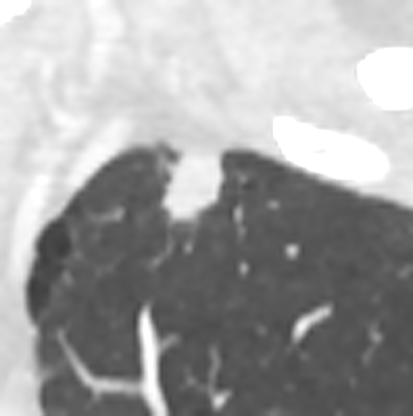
Chest CT, magnified coronal reformat, lung window (level -600, width 1600 HU).
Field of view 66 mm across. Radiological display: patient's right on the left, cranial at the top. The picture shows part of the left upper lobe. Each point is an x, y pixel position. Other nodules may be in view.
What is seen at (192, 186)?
Solid nodule in the left upper lobe, about 12 by 9 mm. It is dense throughout, with no ground-glass part.